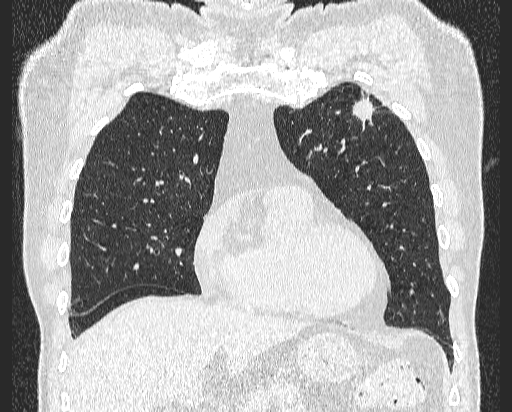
CT of the lungs, coronal reformat, lung window settings.
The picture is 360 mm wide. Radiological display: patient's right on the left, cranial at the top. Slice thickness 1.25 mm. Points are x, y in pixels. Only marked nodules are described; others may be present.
A solid nodule is seen in the left upper lobe; it measures about 20 by 15 mm on this plane. Location on the image: (363, 108).